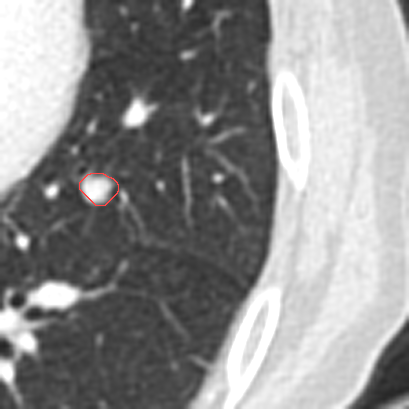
Chest CT, targeted transverse slice, lung window (level -550, width 1400 HU).
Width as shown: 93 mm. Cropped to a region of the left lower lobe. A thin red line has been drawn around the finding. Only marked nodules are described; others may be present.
A solid nodule is seen in the left lower lobe; it measures about 0.8 x 0.7 cm on this slice.